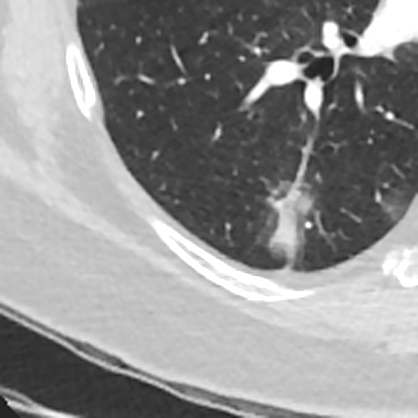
Chest CT, targeted axial slice, lung window.
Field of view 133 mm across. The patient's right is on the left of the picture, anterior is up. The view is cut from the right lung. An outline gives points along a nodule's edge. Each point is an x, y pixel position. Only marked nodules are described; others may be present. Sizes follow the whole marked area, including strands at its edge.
{"findings": "Cluster of touching nodules or irregular nodule in the right lung, about 20 by 10 mm.", "position": "307,198 280,210 279,229 272,241 272,248 283,249 291,259 298,251 297,213 306,213 313,206."}